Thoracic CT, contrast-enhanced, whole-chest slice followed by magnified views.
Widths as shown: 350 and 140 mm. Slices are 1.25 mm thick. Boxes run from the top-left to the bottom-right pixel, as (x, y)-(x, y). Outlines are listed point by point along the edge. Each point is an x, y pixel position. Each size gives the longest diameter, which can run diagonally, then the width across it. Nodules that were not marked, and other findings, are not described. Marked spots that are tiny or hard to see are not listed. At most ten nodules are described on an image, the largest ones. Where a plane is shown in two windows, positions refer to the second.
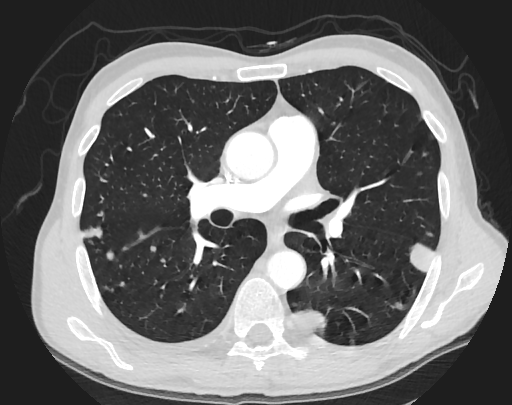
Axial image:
There are 11 pulmonary nodules on this slice. (1) 15 x 10 mm nodule in the right mid zone, close to the pleura, outline (101, 228) (99, 226) (95, 228) (91, 226) (88, 229) (81, 231) (82, 238) (87, 238) (96, 235) (100, 238). (2) Nodule, 7 mm, in the mid zone of the right lung, within (106, 251)-(113, 260). (3) Nodule, 4 mm, in the mid zone of the right lung, posterior, within (119, 282)-(125, 286). (4) 5 mm nodule in the mid zone of the right lung, at (153, 248). (5) 4 x 2 mm nodule in the right mid zone, away from the chest wall, at (163, 260). (6) Nodule, 4 mm, in the left mid zone, posterior, at (295, 305). (7) Solid nodule, 23 x 15 mm, in the mid zone of the left lung, posterior, outline (294, 313) (295, 318) (306, 328) (313, 332) (320, 333) (325, 325) (323, 317) (315, 310) (305, 309). (8) 7 mm nodule in the mid zone of the left lung, posteriorly, within (395, 302)-(403, 310). (9) Solid nodule, 21 x 18 mm, in the left mid lung, abutting the pleura, outline (416, 243) (410, 250) (409, 261) (420, 271) (426, 272) (433, 258) (433, 250) (422, 243). (10) 5 mm nodule in the mid zone of the left lung, peripheral, at (425, 154).
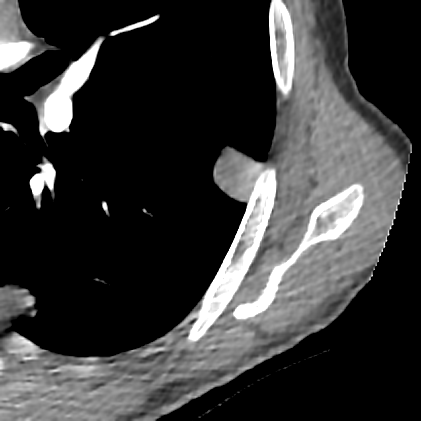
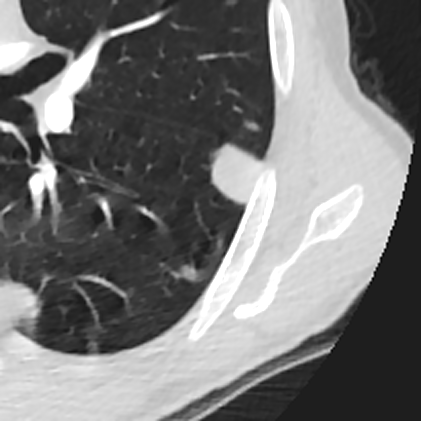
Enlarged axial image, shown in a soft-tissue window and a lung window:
This slice shows at least two nodules. (1) Nodule, 7 mm, in the left lung, within (181, 265)-(198, 282). (2) 21 x 18 mm solid nodule in the mid zone of the left lung, against the costal pleura, outline (224, 144) (212, 158) (210, 182) (232, 202) (245, 204) (258, 181) (260, 159) (237, 144).
Conclusion: These slices show multiple nodules in both lungs.